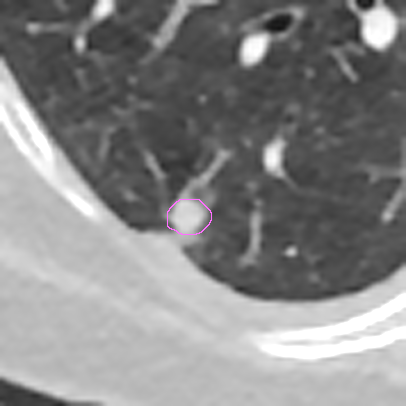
Chest CT, targeted axial slice, lung window settings.
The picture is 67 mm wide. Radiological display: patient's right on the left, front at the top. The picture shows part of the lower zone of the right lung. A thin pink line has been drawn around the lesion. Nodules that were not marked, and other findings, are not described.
Description: Solid pulmonary nodule in the lower zone of the right lung, about 0.7 x 0.6 cm.